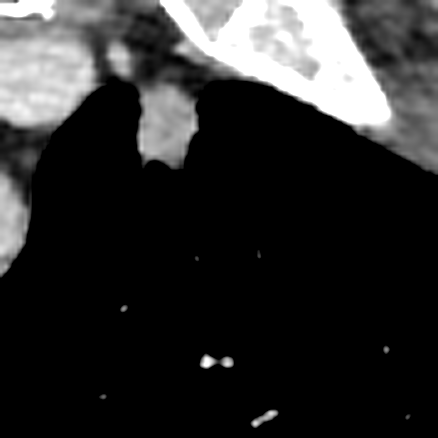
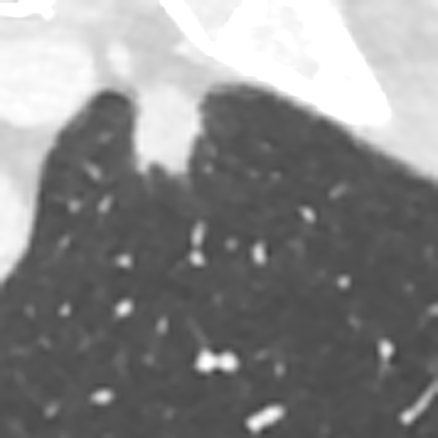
CT of the chest, several views of one nodule.
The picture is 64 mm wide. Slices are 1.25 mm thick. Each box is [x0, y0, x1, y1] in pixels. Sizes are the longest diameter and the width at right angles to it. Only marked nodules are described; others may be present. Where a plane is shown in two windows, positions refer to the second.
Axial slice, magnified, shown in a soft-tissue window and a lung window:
Solid nodule in the lung, in contact with the chest wall pleura, about 15 x 12 mm. It is of soft-tissue attenuation, about 70 HU. It lies within [135, 84, 206, 176].
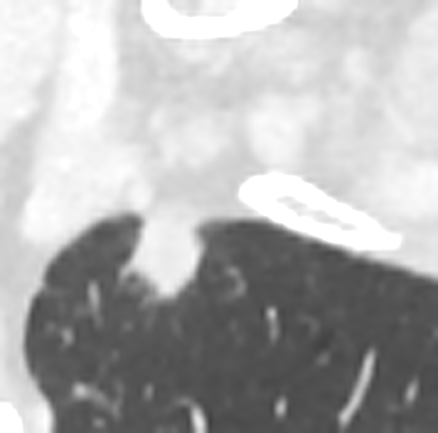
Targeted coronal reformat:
This plane shows a solid nodule of about 12 x 12 mm in the lung. Position: [128, 213, 204, 288].
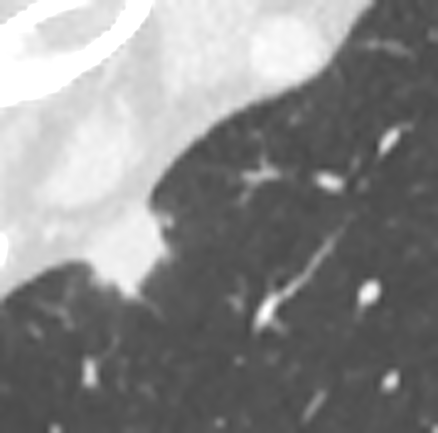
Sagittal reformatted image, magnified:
A solid nodule is seen in the lung; it measures about 14 x 10 mm on this plane. Position: [86, 213, 171, 288].
Summary: Solid nodule in the lung. It has a volume of about 730 mm³ and a craniocaudal extent of 11 mm.